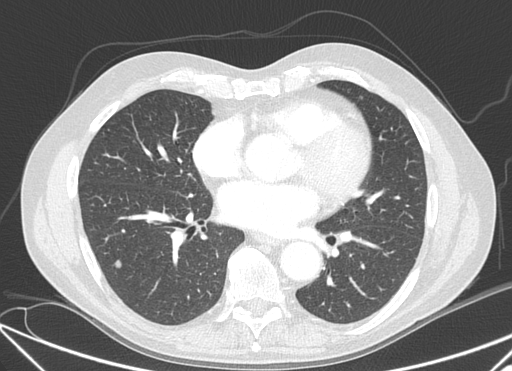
CT of the lungs with intravenous contrast, transverse slice, lung window settings.
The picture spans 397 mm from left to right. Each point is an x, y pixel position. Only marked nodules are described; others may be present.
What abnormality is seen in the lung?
Solid nodule in the right lung, posterior, subpleural, about 6 mm.
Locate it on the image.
It lies at (118, 264).